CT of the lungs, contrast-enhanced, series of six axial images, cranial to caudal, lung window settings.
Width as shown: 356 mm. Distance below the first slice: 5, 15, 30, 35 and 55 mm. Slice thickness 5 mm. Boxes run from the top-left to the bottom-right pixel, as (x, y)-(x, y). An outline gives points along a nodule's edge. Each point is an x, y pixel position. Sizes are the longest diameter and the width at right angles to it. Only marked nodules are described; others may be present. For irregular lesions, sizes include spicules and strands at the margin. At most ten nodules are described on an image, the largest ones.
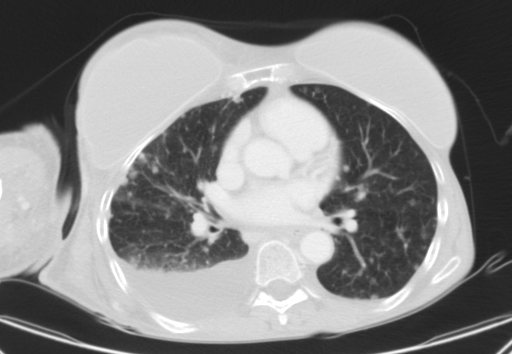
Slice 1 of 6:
12 nodules are seen on this slice. (1) 1.0 x 0.9 cm solid lesion in the right lower lung, anteriorly, within (138, 153)-(152, 164). (2) 0.8 x 0.5 cm nodule in the right lung, at (155, 168). (3) Nodule, 0.7 x 0.5 cm, in the right lung, anteriorly, against the costal pleura, within (233, 96)-(243, 103). (4) 0.5 x 0.5 cm nodule in the left mid lung, within (343, 166)-(349, 172). (5) Nodule, 0.5 x 0.4 cm, in the left mid zone, posteriorly, surrounded by aerated lung, at (371, 260). (6) Nodule, 0.6 x 0.4 cm, in the left mid zone, posterior, within (370, 278)-(376, 285). (7) Nodule, 0.6 x 0.4 cm, in the mid zone of the left lung, posteriorly, in contact with the chest wall pleura, within (371, 294)-(379, 298). (8) Nodule, 0.5 x 0.4 cm, in the left mid zone, surrounded by aerated lung, within (409, 199)-(415, 204). (9) 0.6 x 0.3 cm nodule in the left mid lung, posterior, abutting the pleura, within (412, 263)-(418, 270). (10) Nodule, 0.7 x 0.4 cm, in the left mid lung, at (423, 236).
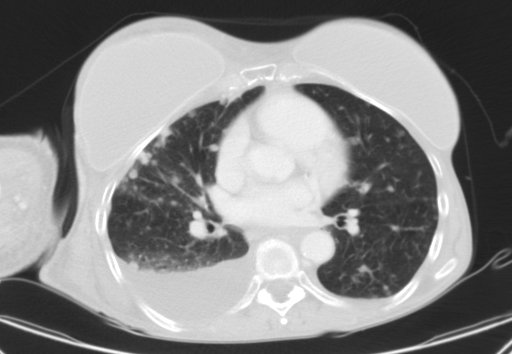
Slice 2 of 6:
At least 12 nodules are seen on this slice. (1) 1.3 x 0.7 cm cluster of touching nodules or irregular nodule in the right lower zone, posterior, abutting the pleura, within (129, 252)-(139, 269). (2) Solid lesion, 1.2 x 1.0 cm, in the right lower zone, anteriorly, within (137, 151)-(152, 165). (3) Solid lesion, 1.9 x 0.7 cm, in the right lower lung, anterior, outline (169, 126) (160, 134) (157, 142) (152, 146) (162, 146) (165, 140) (172, 135) (173, 132). (4) 0.5 x 0.4 cm nodule in the right lung, surrounded by aerated lung, within (170, 201)-(177, 206). (5) Nodule, 0.8 x 0.6 cm, in the right lung, surrounded by aerated lung, within (173, 175)-(180, 185). (6) Nodule, 0.7 x 0.6 cm, in the right lung, within (208, 144)-(217, 151). (7) 0.5 x 0.4 cm nodule in the right lower lung, anteriorly, within (219, 100)-(226, 105). (8) Nodule, 0.7 x 0.5 cm, in the left mid lung, anteriorly, within (351, 138)-(360, 144). (9) 0.5 x 0.4 cm nodule in the left mid zone, posteriorly, peripheral, within (382, 285)-(388, 290). (10) 0.6 x 0.5 cm nodule in the left mid lung, surrounded by aerated lung, within (386, 186)-(394, 192).
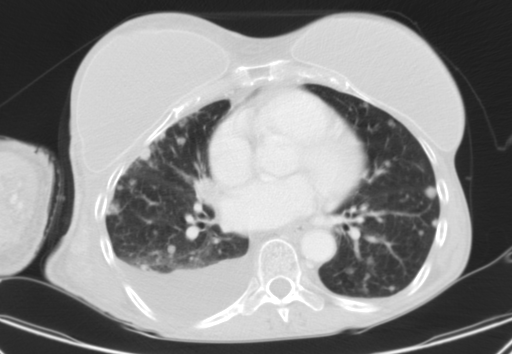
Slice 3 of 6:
Numerous pulmonary nodules are seen on this slice. (1) 1.2 x 0.8 cm nodule in the lower zone of the right lung, within (107, 199)-(119, 213). (2) Nodule, 0.7 x 0.4 cm, in the lower zone of the right lung, posterior, away from the chest wall, at (155, 233). (3) Nodule, 1.0 x 0.7 cm, in the lower zone of the right lung, posteriorly, peripheral, within (167, 246)-(174, 257). (4) Irregular nodule or cluster of touching nodules, 1.0 x 0.7 cm, in the lower zone of the right lung, anteriorly, subpleural, within (177, 131)-(186, 145). (5) Elongated opacity, 1.8 x 0.6 cm, in the right lower zone, anterior, outline (199, 111) (196, 111) (179, 121) (179, 127) (184, 126) (186, 123) (186, 117) (192, 118) (191, 114) (199, 113). (6) Nodule, 0.8 x 0.6 cm, in the left lung, posteriorly, within (343, 267)-(354, 274). (7) Irregular nodule or cluster of touching nodules, 1.4 x 0.5 cm, in the left lung, posteriorly, peripheral, within (362, 273)-(369, 292). (8) 0.7 x 0.5 cm nodule in the left lower zone, anterior, within (387, 119)-(395, 127). (9) Nodule, 1.1 x 0.8 cm, in the left lung, in contact with the chest wall pleura, within (424, 187)-(437, 201). (10) 0.6 x 0.6 cm nodule in the left lung, abutting the pleura, within (430, 218)-(438, 227).
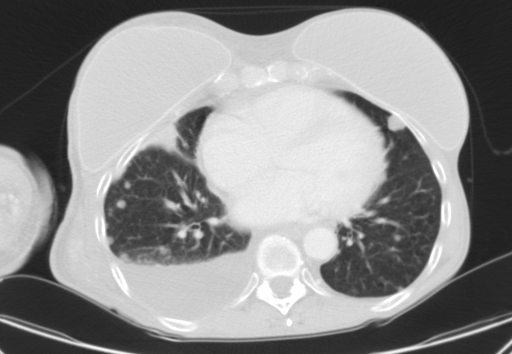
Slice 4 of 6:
At least 11 lesions are seen on this slice. (1) 0.5 x 0.4 cm nodule in the right lower lung, posterior, against the costal pleura, at (107, 226). (2) 0.8 x 0.4 cm nodule in the lower zone of the right lung, at (110, 211). (3) 0.8 x 0.5 cm nodule in the right lower zone, posteriorly, abutting the pleura, within (106, 236)-(113, 247). (4) Nodule, 0.8 x 0.7 cm, in the right lower zone, within (115, 198)-(125, 208). (5) 1.4 x 0.6 cm irregular nodule or cluster of touching nodules in the lower zone of the right lung, posteriorly, in contact with the chest wall pleura, within (119, 252)-(138, 261). (6) 0.9 x 0.6 cm nodule in the right lower lung, subpleural, within (125, 178)-(132, 190). (7) Group of merging nodules or irregular mass, 4.4 x 2.5 cm, in the right lower zone, anterior, outline (186, 143) (174, 125) (168, 125) (147, 141) (128, 165) (132, 165) (133, 159) (139, 153) (150, 150) (161, 150) (183, 157) (179, 152) (176, 137) (178, 135) (185, 146). (8) Nodule, 0.9 x 0.7 cm, in the lower zone of the right lung, posterior, peripheral, within (159, 244)-(169, 255). (9) Nodule, 1.4 x 1.1 cm, in the left lower lung, anteriorly, against the costal pleura, within (387, 114)-(405, 131). (10) 0.6 x 0.5 cm nodule in the lower zone of the left lung, surrounded by aerated lung, within (394, 236)-(401, 242).
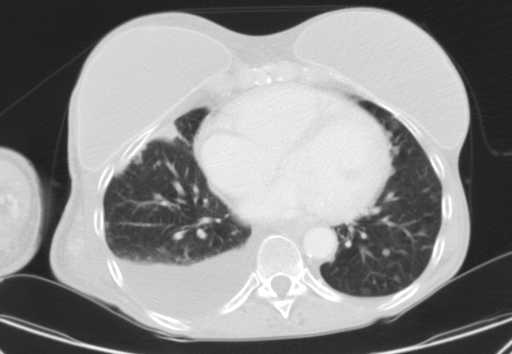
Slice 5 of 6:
At least six lesions are seen on this slice. (1) 0.5 x 0.4 cm nodule in the lower zone of the right lung, posteriorly, in contact with the chest wall pleura, at (107, 225). (2) Group of merging nodules or irregular mass, 5.7 x 2.0 cm, in the right lower lung, anterior, outline (174, 122) (170, 121) (146, 145) (129, 157) (114, 177) (123, 174) (132, 160) (139, 165) (140, 153) (149, 143) (172, 143) (176, 138) (186, 143). (3) 0.5 x 0.3 cm nodule in the right lower lung, at (159, 161). (4) Nodule, 0.6 x 0.5 cm, in the left lower lung, posterior, surrounded by aerated lung, within (383, 247)-(389, 255). (5) Nodule, 0.6 x 0.5 cm, in the left lower zone, anterior, within (386, 130)-(393, 137). (6) Nodule, 1.0 x 0.6 cm, in the left lower lung, anterior, within (390, 144)-(399, 156).
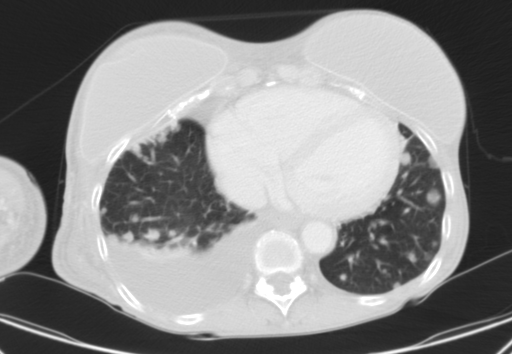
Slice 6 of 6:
Numerous pulmonary lesions are seen on this slice. (1) Nodule, 0.7 x 0.7 cm, in the right lower zone, posteriorly, within (129, 213)-(138, 223). (2) Elongated opacity, 5.8 x 1.2 cm, in the right lower zone, posterior, outline (109, 235) (109, 239) (115, 245) (154, 253) (184, 253) (190, 250) (190, 247) (169, 247) (166, 245) (159, 248) (149, 246) (143, 241) (134, 241) (129, 231) (121, 236) (116, 234). (3) 1.2 x 0.9 cm nodule in the right lower lung, posteriorly, within (144, 229)-(160, 242). (4) Irregular mass or group of merging nodules, 4.0 x 1.5 cm, in the right lower zone, anteriorly, within (130, 121)-(181, 160). (5) Nodule, 0.6 x 0.5 cm, in the right lower lung, posteriorly, within (167, 230)-(174, 237). (6) 0.7 x 0.5 cm nodule in the lower zone of the left lung, posteriorly, close to the pleura, within (382, 270)-(391, 278). (7) Nodule, 1.0 x 0.7 cm, in the lower zone of the left lung, anteriorly, within (403, 153)-(410, 165). (8) Cluster of touching nodules or irregular nodule, 1.8 x 0.8 cm, in the left lower lung, posterior, abutting the pleura, within (408, 251)-(433, 262). (9) 1.1 x 0.6 cm nodule in the left lower lung, abutting the pleura, within (427, 155)-(437, 168). (10) Nodule, 1.2 x 1.1 cm, in the left lower zone, abutting the pleura, within (426, 187)-(440, 204).
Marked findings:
These slices show multiple lesions in both lungs.